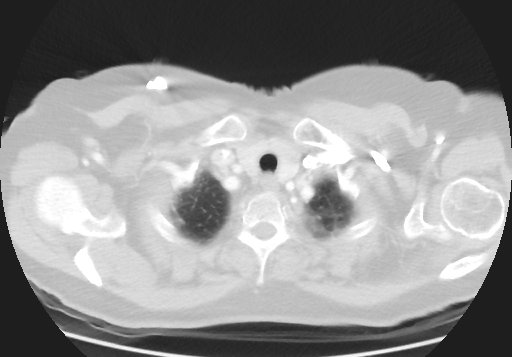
Thoracic CT with intravenous contrast, series of five axial images, cranial to caudal, lung window settings.
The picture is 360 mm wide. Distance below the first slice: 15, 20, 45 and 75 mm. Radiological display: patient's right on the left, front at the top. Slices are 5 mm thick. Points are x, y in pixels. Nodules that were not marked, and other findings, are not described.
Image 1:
No nodule is marked on this slice.
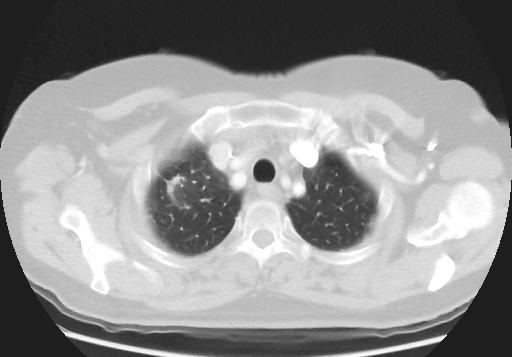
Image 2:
Solid nodule in the right upper zone, about 1.5 x 0.8 cm. Location on the image: (171, 185).
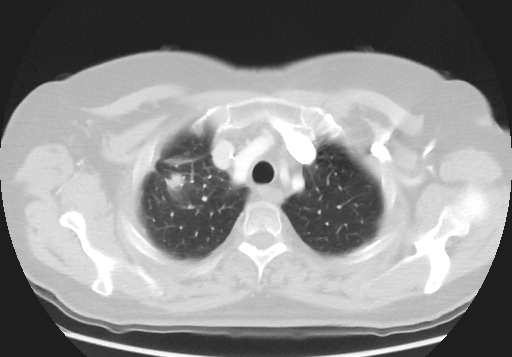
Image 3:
At this level it is about 1.1 x 0.8 cm. Location on the image: (176, 180).
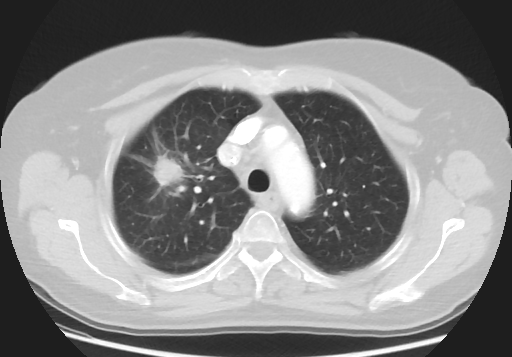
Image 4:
At this level it is about 1.9 x 1.8 cm. It lies at (167, 170).
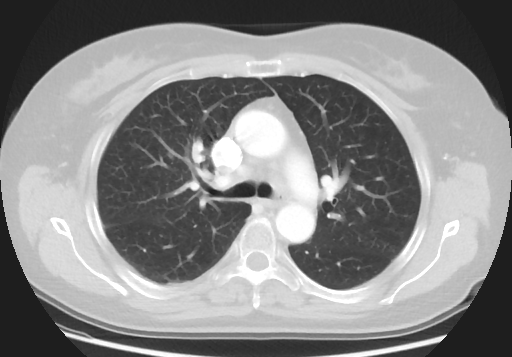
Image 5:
No nodule is recorded at this level.
Summary: Solid nodule in the right upper zone, up to 1.9 cm on these images.